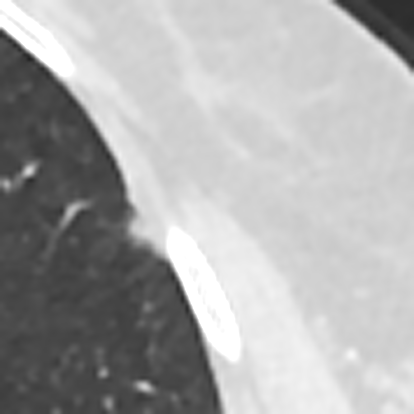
CT of the lungs, targeted axial image, lung window settings.
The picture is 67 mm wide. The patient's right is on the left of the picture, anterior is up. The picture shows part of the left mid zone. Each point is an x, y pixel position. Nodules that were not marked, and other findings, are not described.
FINDINGS: There is a solid nodule in the left mid zone, in contact with the chest wall pleura, measuring about 0.8 x 0.4 cm. It lies at (145, 233).